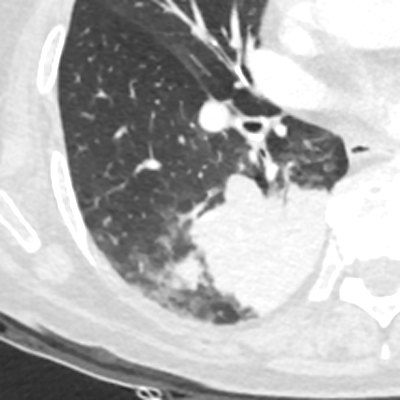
Thoracic CT, magnified axial slice, lung window settings.
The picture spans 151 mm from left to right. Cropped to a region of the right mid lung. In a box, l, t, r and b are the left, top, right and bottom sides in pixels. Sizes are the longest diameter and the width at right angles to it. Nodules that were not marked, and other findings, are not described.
- Findings: Solid mass in the mid zone of the right lung, about 70 x 52 mm.
- Appearance: It is of uniform soft-tissue density and hides the vessels within it.
- Position: It lies within l=170, t=176, r=330, b=317.